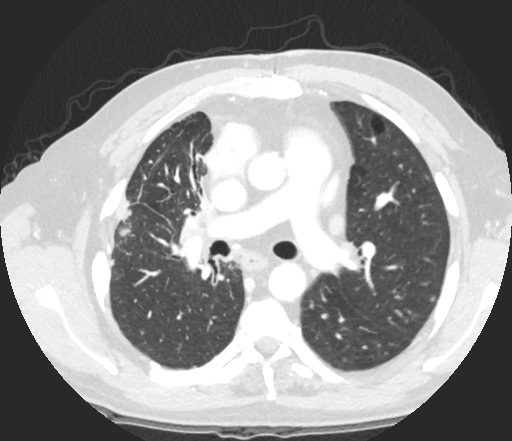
CT of the lungs with intravenous contrast, axial slice, lung window settings.
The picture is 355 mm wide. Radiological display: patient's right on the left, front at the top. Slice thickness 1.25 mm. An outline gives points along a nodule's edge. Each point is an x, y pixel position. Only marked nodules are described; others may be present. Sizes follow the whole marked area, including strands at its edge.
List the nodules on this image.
This slice shows two pulmonary nodules. (1) 0.6 x 0.4 cm nodule in the right lung, in contact with the chest wall pleura, at (113, 262). (2) Solid nodule, 2.6 x 1.1 cm, in the right mid zone, outline 125,199 124,205 118,209 119,219 127,225 126,227 123,227 117,233 120,236 125,236 131,231 125,223 131,215 131,210 128,208 129,202.